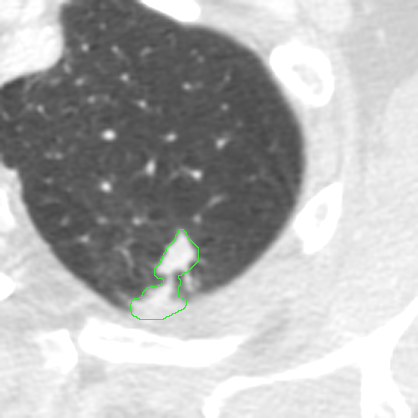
Chest CT, magnified axial slice, lung window (level -600, width 1600 HU).
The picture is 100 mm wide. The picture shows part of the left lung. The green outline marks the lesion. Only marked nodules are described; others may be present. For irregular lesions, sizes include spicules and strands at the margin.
Solid pulmonary nodule in the left lung, in contact with the chest wall pleura, about 2.3 x 1.1 cm. It is of uniform soft-tissue density and hides the vessels within it.